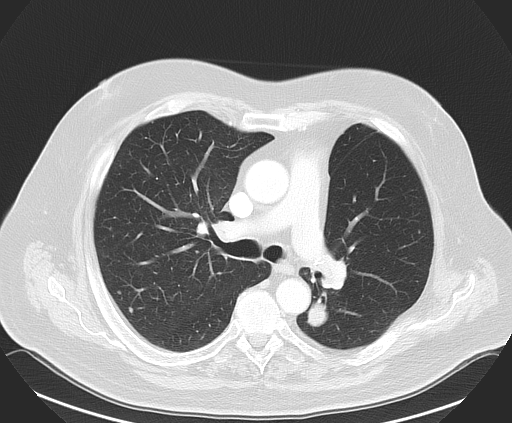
Chest CT, contrast-enhanced, axial slice, lung window.
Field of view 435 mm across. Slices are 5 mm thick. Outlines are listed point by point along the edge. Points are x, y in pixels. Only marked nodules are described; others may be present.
{"findings": "This slice shows three pulmonary nodules. (1) 5 by 3 mm lung nodule in the right lung, posteriorly, close to the pleura, at (119, 293). (2) Lung nodule, 5 mm, in the right lung, posterior, peripheral, at (130, 310). (3) 23 by 18 mm solid lung nodule in the left mid zone, posterior, outline (321, 302) (315, 303) (309, 310) (308, 318) (306, 322) (310, 326) (319, 327) (326, 321) (328, 317) (327, 309) (325, 305).", "impression": "Three pulmonary nodules in both lungs, the largest 23 mm on this slice."}